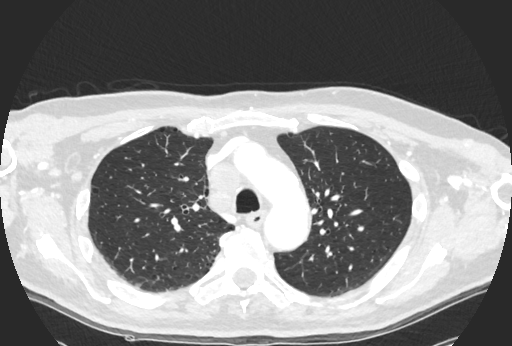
Chest CT, five axial slices from top to bottom, lung window (level -550, width 1400 HU).
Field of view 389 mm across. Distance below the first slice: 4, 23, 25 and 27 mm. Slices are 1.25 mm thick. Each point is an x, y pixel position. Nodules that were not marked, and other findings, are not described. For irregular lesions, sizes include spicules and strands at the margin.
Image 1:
No marked nodule on this slice.
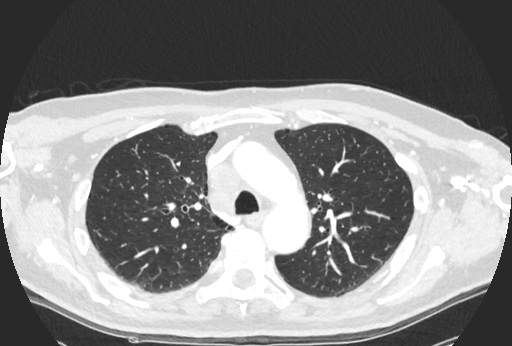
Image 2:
No marked nodule on this slice.
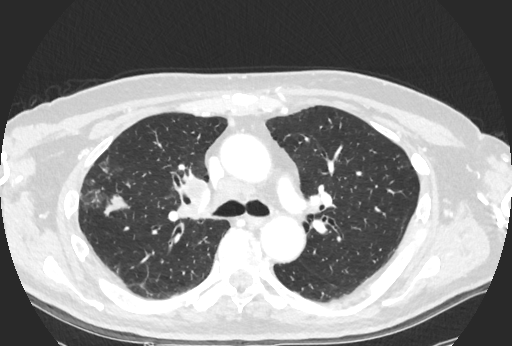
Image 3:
Solid nodule in the right lung, about 1.6 x 1.0 cm. Position: (117, 203).
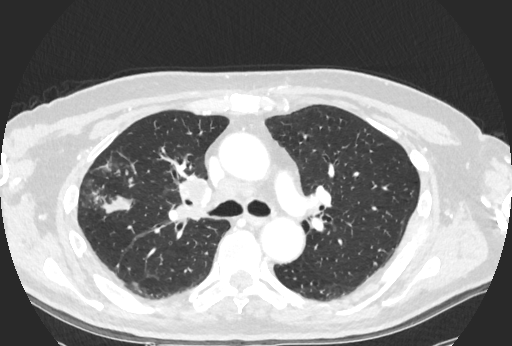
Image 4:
There is an irregularly shaped solid nodule in the right lung, surrounded by aerated lung, measuring about 2.0 x 1.1 cm. It lies at (119, 204).
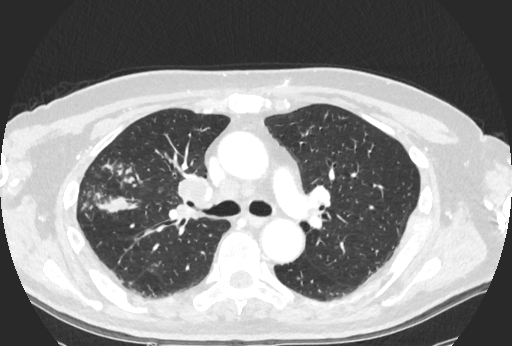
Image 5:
A lobulated or irregular solid nodule is seen in the right lung, away from the chest wall; it measures about 2.8 x 1.0 cm on this slice. It lies at (120, 203).
Summary: Solid nodule in the right lung, up to 2.8 cm on these images.